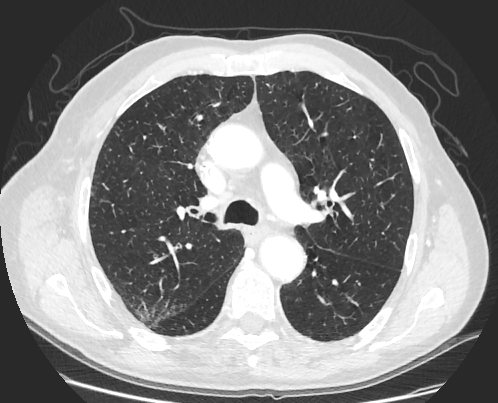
Chest CT, contrast-enhanced, series of three axial images, cranial to caudal, lung window settings.
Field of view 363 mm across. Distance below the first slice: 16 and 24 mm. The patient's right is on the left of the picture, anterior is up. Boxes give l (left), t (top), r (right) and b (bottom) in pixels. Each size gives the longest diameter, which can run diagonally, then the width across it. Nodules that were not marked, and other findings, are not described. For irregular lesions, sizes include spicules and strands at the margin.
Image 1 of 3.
No nodule is recorded at this level.
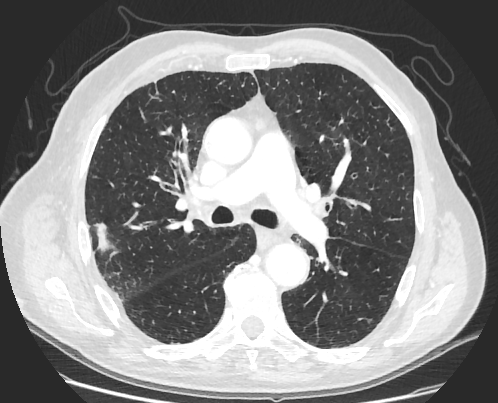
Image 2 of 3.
There is an irregularly shaped solid nodule in the mid zone of the right lung, peripheral, measuring about 2.5 x 1.6 cm. Location on the image: l=94, t=224, r=118, b=253.
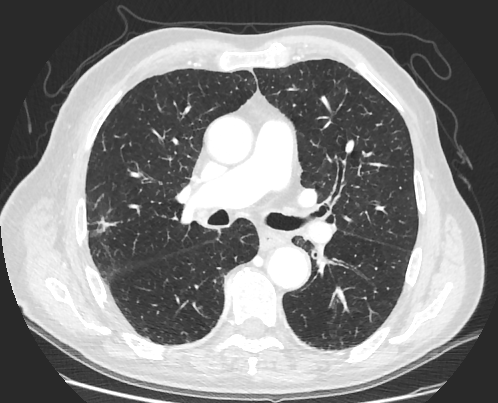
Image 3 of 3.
The nodule measures about 1.0 x 0.9 cm here. Its bounding box is l=98, t=217, r=110, b=231.
Conclusion: Solid nodule in the right mid zone, up to 2.5 cm on these images.